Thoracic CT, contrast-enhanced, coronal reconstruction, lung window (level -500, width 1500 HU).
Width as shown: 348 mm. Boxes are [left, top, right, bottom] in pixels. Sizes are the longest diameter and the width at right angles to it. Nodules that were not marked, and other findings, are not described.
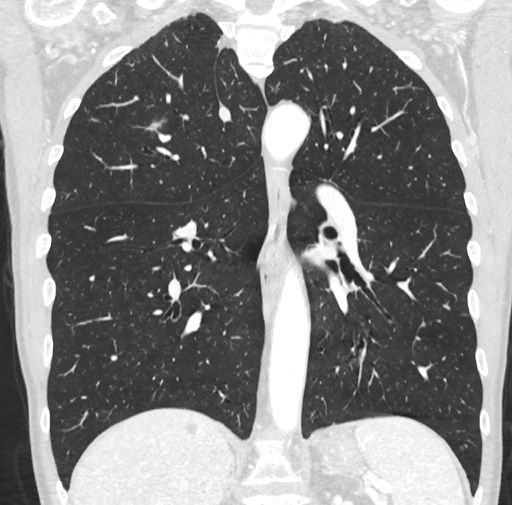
- Findings: A lesion is seen in the right apical zone; it measures about 1.2 x 0.9 cm on this plane.
- Position: It lies within [218, 38, 234, 50].